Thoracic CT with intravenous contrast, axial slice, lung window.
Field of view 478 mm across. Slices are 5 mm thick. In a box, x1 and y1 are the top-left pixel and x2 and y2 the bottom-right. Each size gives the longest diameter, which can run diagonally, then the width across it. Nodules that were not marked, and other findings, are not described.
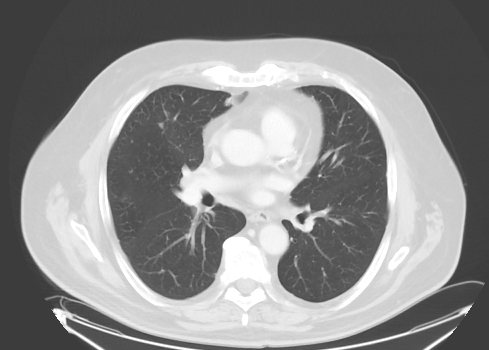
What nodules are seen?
This slice shows two pulmonary nodules. (1) Nodule, 8 x 6 mm, in the mid zone of the right lung, anteriorly, surrounded by aerated lung, within x1=157 y1=122 x2=163 y2=129. (2) 12 x 8 mm nodule in the right mid lung, anterior, against the mediastinum or hilum, within x1=224 y1=97 x2=232 y2=107.